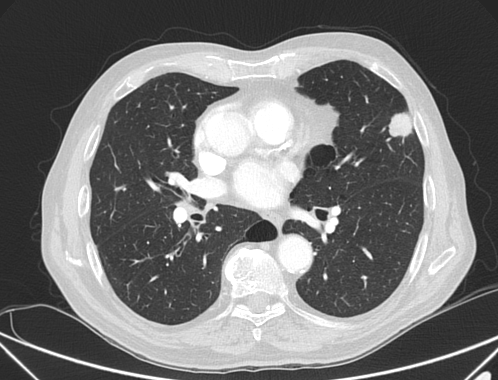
Thoracic CT, contrast-enhanced, transverse slice, lung window (level -500, width 1500 HU).
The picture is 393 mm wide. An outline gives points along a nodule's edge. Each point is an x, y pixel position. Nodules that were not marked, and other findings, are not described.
On this image: This slice shows a solid nodule of about 2.0 x 1.8 cm in the left mid zone, anteriorly, against the costal pleura. It is of uniform soft-tissue density and hides the vessels within it. Its edge follows 407,115 404,114 395,115 389,125 391,134 405,135 410,131 411,119.
Summary: Left mid zone: solid nodule, 2.0 cm.